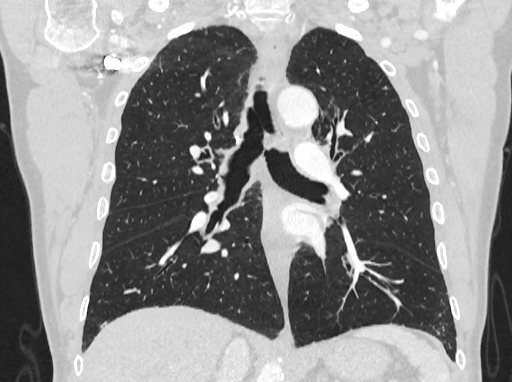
CT of the chest with intravenous contrast, coronal reconstruction, lung window.
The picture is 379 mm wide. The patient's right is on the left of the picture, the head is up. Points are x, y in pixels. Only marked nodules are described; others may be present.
There is a nodule in the left upper lobe, measuring about 0.3 x 0.2 cm. Location on the image: (386, 87).